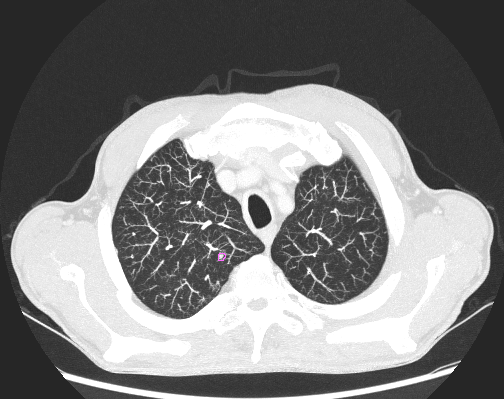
CT of the chest, axial MIP over 11 mm, lung window.
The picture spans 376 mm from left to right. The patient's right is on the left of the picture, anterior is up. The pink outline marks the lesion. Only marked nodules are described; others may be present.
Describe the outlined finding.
This projection shows a nodule of about 5 mm in the right lung.